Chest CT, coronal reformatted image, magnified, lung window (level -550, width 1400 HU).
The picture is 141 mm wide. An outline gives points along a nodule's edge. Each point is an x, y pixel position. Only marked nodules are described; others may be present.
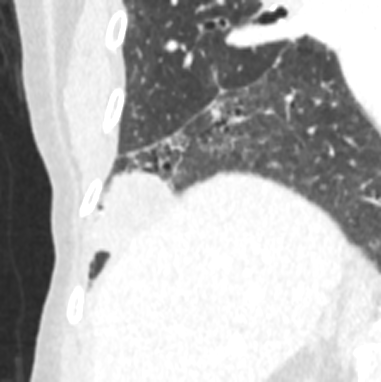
FINDINGS: Ovoid solid lesion in the lung, about 37 x 24 mm. Its edge follows 177,193 152,173 120,173 103,196 103,209 96,213 94,248 117,248 134,240 143,229 160,221 178,204.